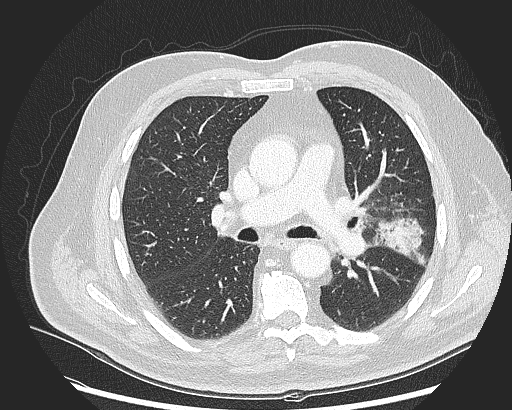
CT of the lungs, axial slice at the level of the middle lung zones, lung window settings.
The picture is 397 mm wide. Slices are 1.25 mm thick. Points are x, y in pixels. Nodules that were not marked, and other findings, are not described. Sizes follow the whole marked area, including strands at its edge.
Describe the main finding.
There is an irregular solid mass in the left mid zone, close to the pleura, measuring about 5.1 x 4.4 cm.
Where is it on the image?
Position: (404, 235).